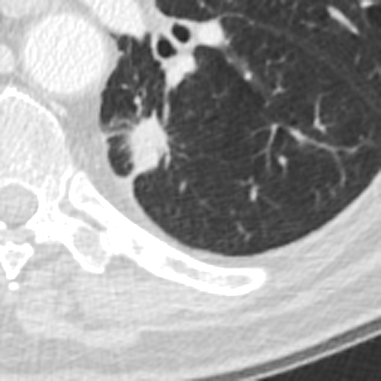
Thoracic CT, four enlarged axial slices from top to bottom, lung window settings.
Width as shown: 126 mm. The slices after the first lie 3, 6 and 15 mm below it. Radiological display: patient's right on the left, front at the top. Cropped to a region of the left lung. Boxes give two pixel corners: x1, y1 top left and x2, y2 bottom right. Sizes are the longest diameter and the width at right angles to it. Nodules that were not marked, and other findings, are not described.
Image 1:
This slice shows a solid pulmonary nodule of about 2.0 x 1.4 cm in the left lung. Its bounding box is x1=132 y1=116 x2=169 y2=175.
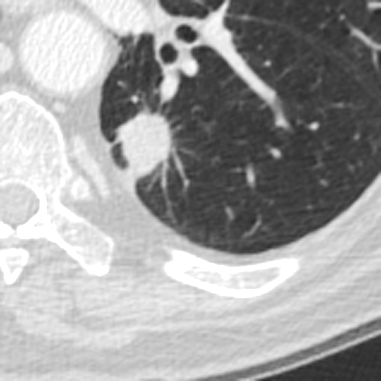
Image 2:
About 2.8 x 1.9 cm here. It is of uniform soft-tissue density and hides the vessels within it. Position: x1=117 y1=115 x2=172 y2=195.
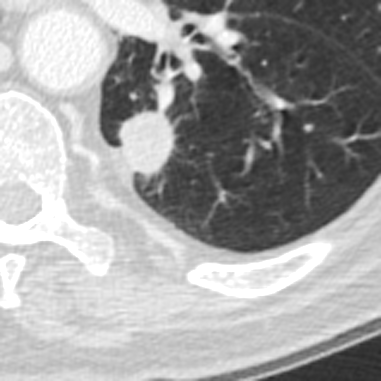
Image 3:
The pulmonary nodule measures about 2.2 x 1.8 cm here. It lies within x1=120 y1=113 x2=174 y2=176.
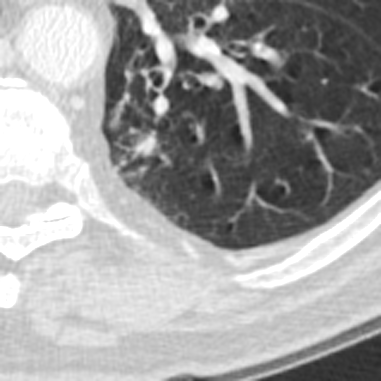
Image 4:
About 0.8 x 0.4 cm here. It is larger on the slices above. Location on the image: x1=137 y1=137 x2=157 y2=155.
Conclusion: Solid pulmonary nodule in the left lung. It is 2.8 x 1.9 cm at its widest and spans 20 mm craniocaudally.